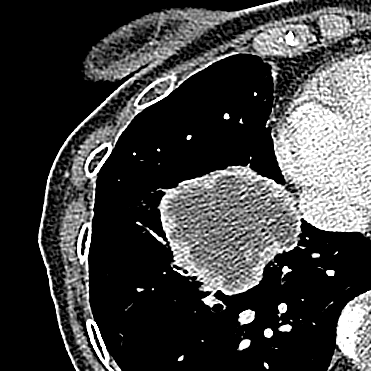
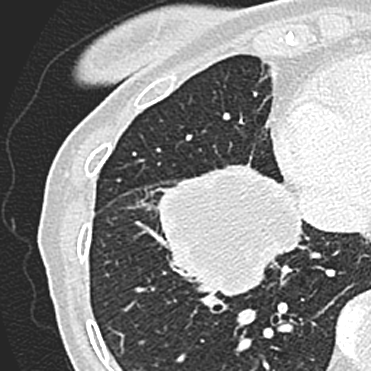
Chest CT, multiplanar views of a mass.
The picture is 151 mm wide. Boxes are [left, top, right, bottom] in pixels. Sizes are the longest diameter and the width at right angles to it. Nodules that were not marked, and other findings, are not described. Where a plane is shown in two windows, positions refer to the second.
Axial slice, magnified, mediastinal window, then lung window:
A solid mass is seen in the lung; it measures about 5.8 x 5.4 cm on this slice. It is dense throughout, with no ground-glass part. It is of soft-tissue attenuation, about 50 HU. It lies within [161, 165, 300, 296].
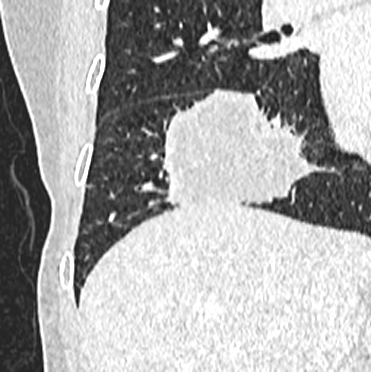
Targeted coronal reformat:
Solid mass in the lung, about 6.3 x 5.0 cm. It lies within [162, 91, 305, 206].
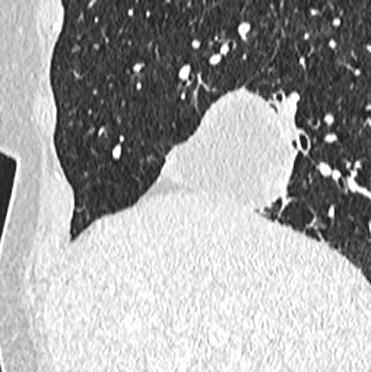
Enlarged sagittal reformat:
This plane shows a solid mass of about 5.8 x 4.9 cm in the lung. It lies within [163, 91, 297, 208].
Impression: Solid mass in the lung. It is 5.8 x 5.4 cm at its widest and spans 48 mm craniocaudally.